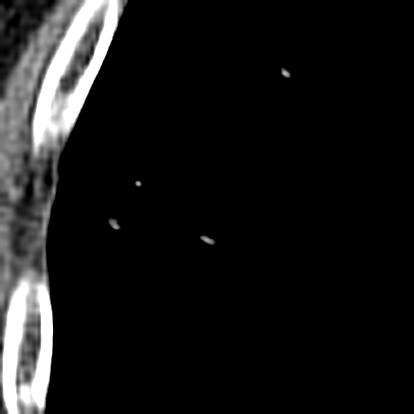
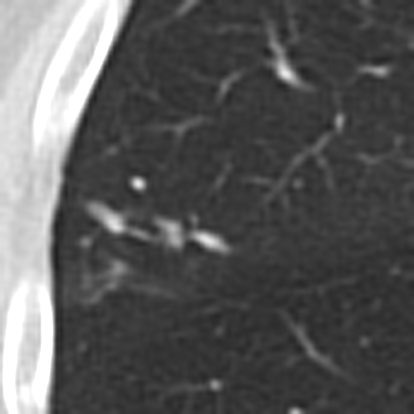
CT of the lungs, magnified axial slice, shown in a soft-tissue window and a lung window.
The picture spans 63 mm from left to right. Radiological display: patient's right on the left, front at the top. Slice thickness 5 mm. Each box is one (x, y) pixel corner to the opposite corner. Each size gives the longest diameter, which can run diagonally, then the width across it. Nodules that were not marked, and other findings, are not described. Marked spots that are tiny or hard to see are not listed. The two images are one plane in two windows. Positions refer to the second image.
There is a lesion in the lung, surrounded by aerated lung, measuring about 12 x 5 mm. It lies within (156, 217) to (230, 254).